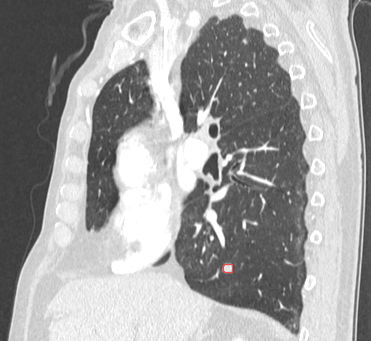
CT of the chest with intravenous contrast, sagittal reconstruction, lung window (level -600, width 1600 HU).
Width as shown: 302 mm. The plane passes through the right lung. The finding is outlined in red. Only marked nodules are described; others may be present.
A solid nodule is seen in the right lower lobe; it measures about 0.7 x 0.7 cm on this plane. It is dense throughout, with no ground-glass part.